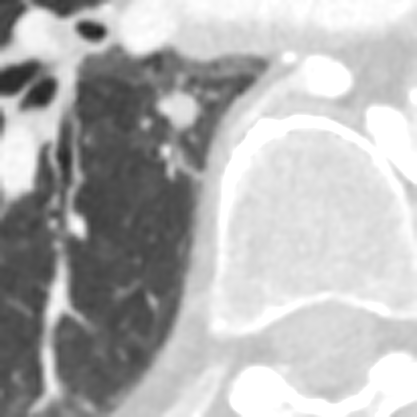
Thoracic CT, six magnified axial slices from top to bottom, lung window (level -500, width 1500 HU).
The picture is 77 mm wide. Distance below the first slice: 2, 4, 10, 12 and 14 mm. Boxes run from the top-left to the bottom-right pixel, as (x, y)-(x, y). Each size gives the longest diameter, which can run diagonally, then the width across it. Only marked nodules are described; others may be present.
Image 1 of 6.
There is a solid nodule in the lung, measuring about 0.5 x 0.5 cm. This slice passes near its upper edge. Location on the image: (170, 101)-(193, 124).
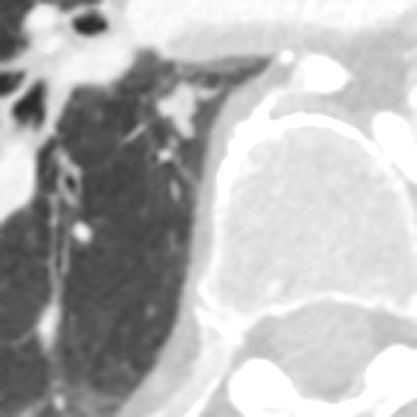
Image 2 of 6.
About 0.5 x 0.4 cm here. It is larger on the slices below. It lies within (170, 89)-(189, 116).
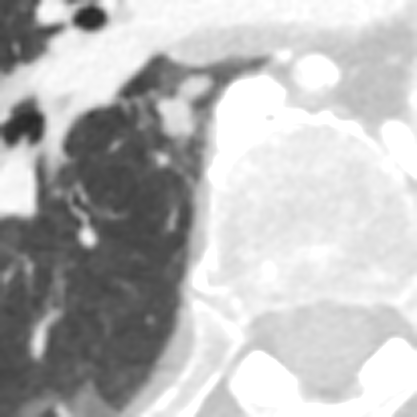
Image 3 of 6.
The nodule measures about 0.6 x 0.5 cm in its largest part here. On this slice it appears as two separate parts. Location on the image: (164, 101)-(189, 131).
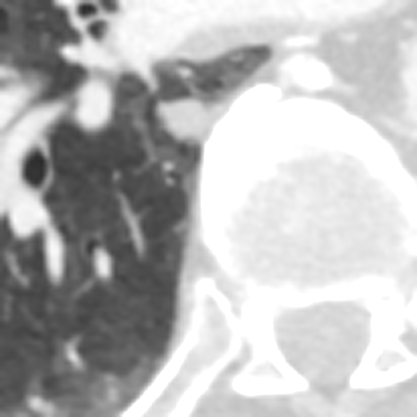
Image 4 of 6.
About 0.8 x 0.7 cm here. Position: (170, 105)-(209, 137).
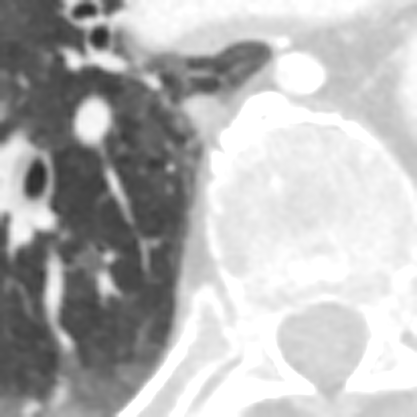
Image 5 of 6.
About 0.6 x 0.6 cm here. Its bounding box is (190, 101)-(224, 133).
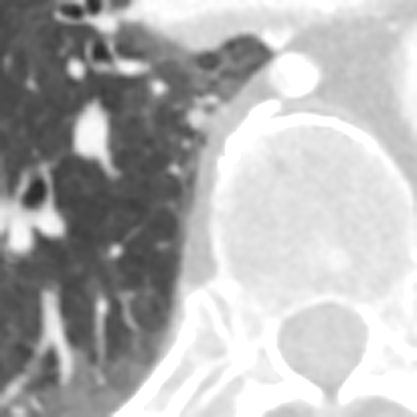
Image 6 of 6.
About 0.2 x 0.2 cm here. This slice passes near its lower edge. Its bounding box is (194, 113)-(205, 124).
Summary: Solid nodule in the lung, up to 0.8 cm on these images.